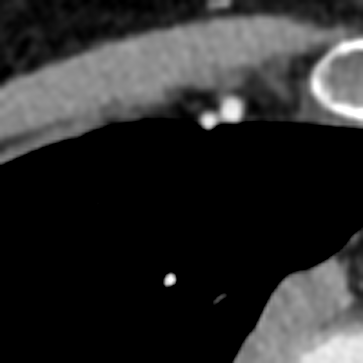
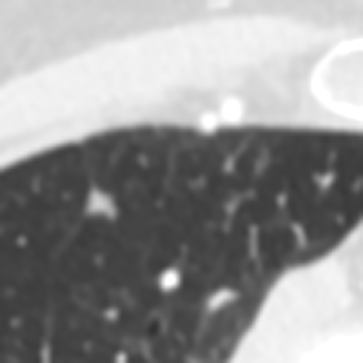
CT of the chest, magnified transverse slice, mediastinal window, then lung window.
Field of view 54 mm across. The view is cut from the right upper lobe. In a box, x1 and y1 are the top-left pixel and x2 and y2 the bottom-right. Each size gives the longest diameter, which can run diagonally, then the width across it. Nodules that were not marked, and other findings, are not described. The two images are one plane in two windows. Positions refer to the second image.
Description: There is a lung nodule in the right upper lobe, subpleural, measuring about 4 mm. Its bounding box is x1=91 y1=196 x2=117 y2=215.
Summary: Lung nodule in the right upper lobe, 4 mm in average diameter.